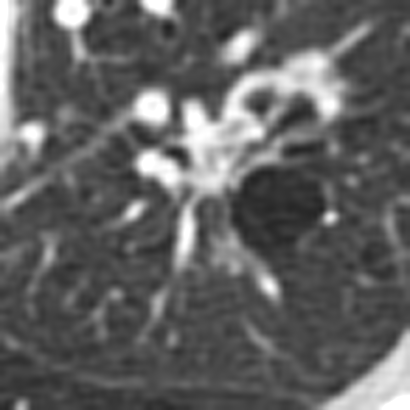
CT of the chest, magnified axial image, lung window (level -550, width 1400 HU).
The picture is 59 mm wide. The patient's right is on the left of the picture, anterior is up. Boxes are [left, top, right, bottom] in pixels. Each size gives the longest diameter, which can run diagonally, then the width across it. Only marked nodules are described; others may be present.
- Findings: Solid nodule in the lung, surrounded by aerated lung, about 13 x 7 mm.
- Position: It lies within [197, 113, 261, 196].
- Impression: Solid nodule in the lung, 13 mm.